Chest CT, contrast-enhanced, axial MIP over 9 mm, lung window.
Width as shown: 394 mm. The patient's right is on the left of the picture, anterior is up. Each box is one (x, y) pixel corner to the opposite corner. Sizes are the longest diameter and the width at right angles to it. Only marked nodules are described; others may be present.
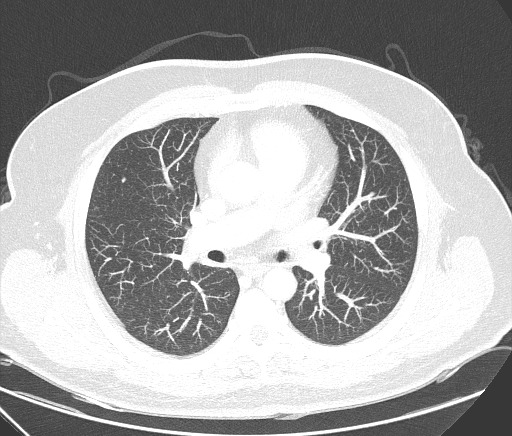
{"findings": "A nodule is seen in the right mid zone, anteriorly; it measures about 0.6 x 0.4 cm on this projection.", "position": "(120, 176) to (126, 183).", "impression": "0.6 cm nodule in the right mid lung."}